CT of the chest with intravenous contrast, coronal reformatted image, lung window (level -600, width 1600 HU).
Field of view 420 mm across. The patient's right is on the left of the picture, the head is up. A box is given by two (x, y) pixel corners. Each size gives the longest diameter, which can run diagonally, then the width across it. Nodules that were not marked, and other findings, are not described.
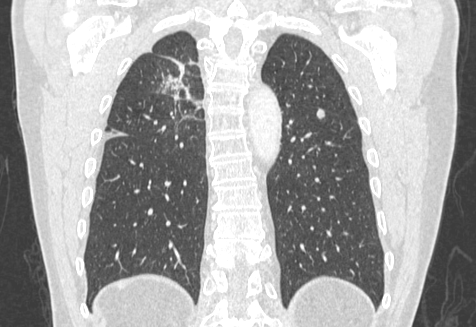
On this image: There is a solid nodule in the left lung, measuring about 8 by 6 mm. It is of uniform soft-tissue density and hides the vessels within it. Its bounding box is (317, 110)-(323, 118).
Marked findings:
Left lung: solid nodule, 7 mm in average diameter.